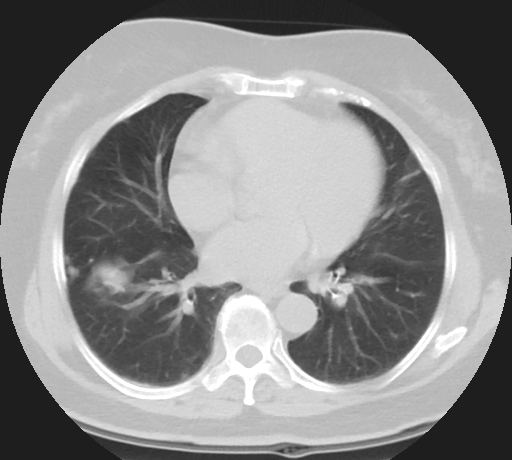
CT of the chest, three axial slices from top to bottom, lung window settings.
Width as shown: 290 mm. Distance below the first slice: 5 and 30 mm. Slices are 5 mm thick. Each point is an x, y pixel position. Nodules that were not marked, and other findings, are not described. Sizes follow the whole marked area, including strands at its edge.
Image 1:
This slice shows a solid lung mass of about 21 x 15 mm in the right lower lobe. Location on the image: (111, 276).
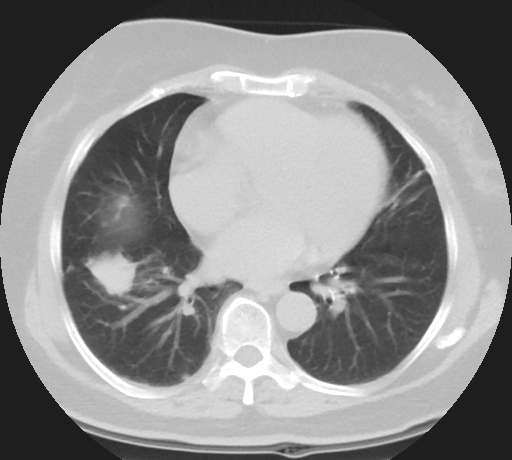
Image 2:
At this level it is about 30 x 24 mm. This is its widest level. It lies at (117, 275).
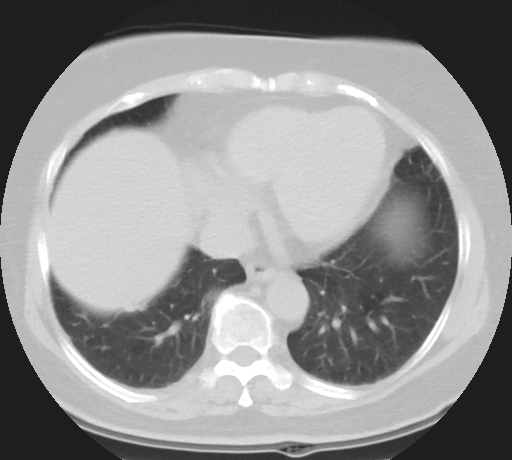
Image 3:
No nodule is marked on this slice.
Summary: Solid lung mass in the right lower lobe, up to 30 mm on these images.